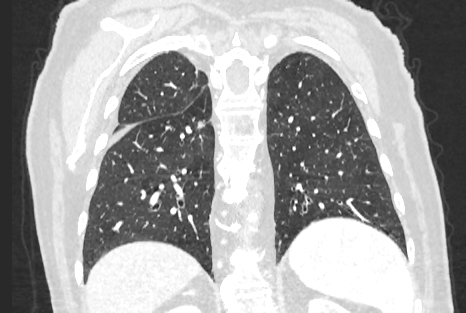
Chest CT, contrast-enhanced, coronal reformat, lung window settings.
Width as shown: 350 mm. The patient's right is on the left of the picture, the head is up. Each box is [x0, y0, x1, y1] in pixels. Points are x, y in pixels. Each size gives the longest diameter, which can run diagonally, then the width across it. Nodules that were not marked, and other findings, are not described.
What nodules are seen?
There are three pulmonary nodules on this plane. (1) Nodule, 2 mm, in the apical zone of the right lung, at (168, 51). (2) Nodule, 3 mm, in the right upper zone, at (194, 84). (3) Solid nodule, 6 mm, in the right lung, within [198, 122, 205, 127].